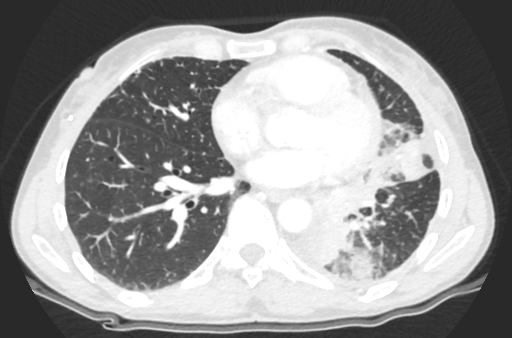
CT of the lungs, contrast-enhanced, transverse slice, lung window settings.
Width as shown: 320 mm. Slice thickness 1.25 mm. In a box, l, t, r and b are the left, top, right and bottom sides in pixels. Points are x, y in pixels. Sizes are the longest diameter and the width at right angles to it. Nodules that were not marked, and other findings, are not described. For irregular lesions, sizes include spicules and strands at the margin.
- Findings: At least two lesions are seen on this slice. (1) 3 mm nodule in the right lower zone, posteriorly, at (112, 255). (2) 106 x 59 mm group of merging nodules or irregular mass in the left lung, posteriorly, within l=301, t=132, r=437, b=281.
- Impression: Multiple pulmonary lesions in both lungs, up to 106 mm here.